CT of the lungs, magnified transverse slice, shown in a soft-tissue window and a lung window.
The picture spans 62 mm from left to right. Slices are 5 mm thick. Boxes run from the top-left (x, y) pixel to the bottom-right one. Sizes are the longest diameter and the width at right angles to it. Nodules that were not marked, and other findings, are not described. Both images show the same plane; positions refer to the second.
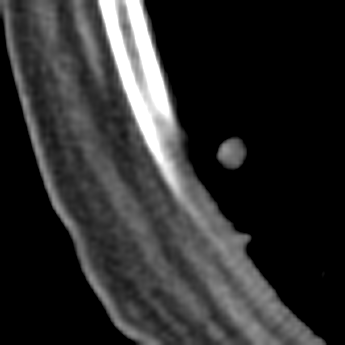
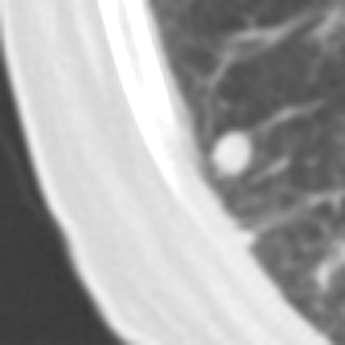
Findings: A solid nodule is seen in the lung; it measures about 10 by 7 mm on this slice. It is dense throughout, with no ground-glass part. Position: (212, 133) to (253, 182).
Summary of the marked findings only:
Solid nodule in the lung, mean diameter 8 mm.